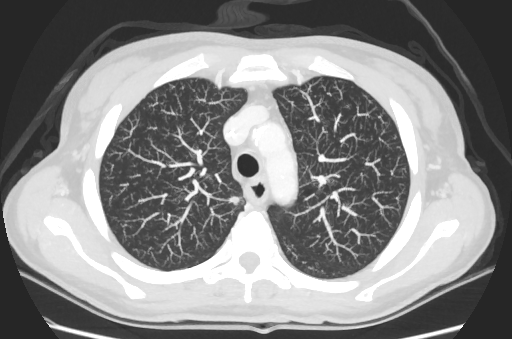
CT of the lungs with intravenous contrast, axial maximum intensity projection, 9 mm slab, lung window.
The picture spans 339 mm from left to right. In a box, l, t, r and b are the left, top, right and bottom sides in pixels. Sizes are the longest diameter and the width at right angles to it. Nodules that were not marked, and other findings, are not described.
On this image: There is a solid nodule in the upper zone of the right lung, measuring about 9 by 7 mm. Its bounding box is l=228, t=196, r=241, b=205.
IMPRESSION: Solid nodule in the right upper zone, 8 mm in average diameter.